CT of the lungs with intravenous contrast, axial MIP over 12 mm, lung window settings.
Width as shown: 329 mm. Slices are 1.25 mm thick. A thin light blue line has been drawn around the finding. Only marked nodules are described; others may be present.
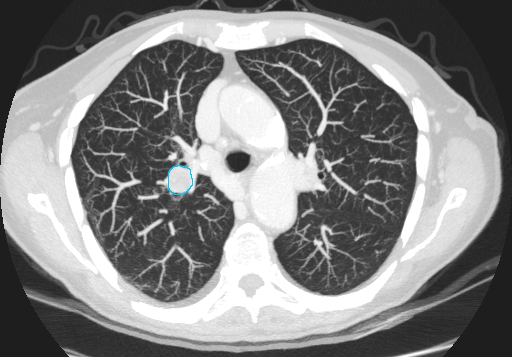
FINDINGS: There is a rounded solid nodule in the right upper zone, measuring about 18 by 16 mm.
Summary: Right upper zone: solid nodule, 18 mm.